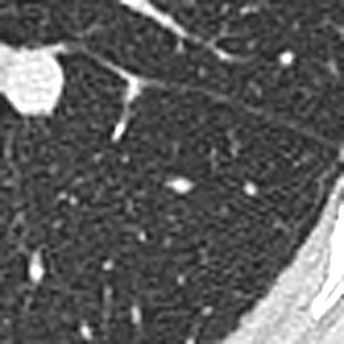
Thoracic CT, targeted axial slice, lung window.
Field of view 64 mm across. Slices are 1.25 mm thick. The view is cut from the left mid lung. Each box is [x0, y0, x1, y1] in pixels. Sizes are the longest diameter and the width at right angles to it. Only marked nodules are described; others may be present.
- Findings: There is a solid lung nodule in the mid zone of the left lung, measuring about 6 x 4 mm.
- Position: Its bounding box is [125, 79, 144, 105].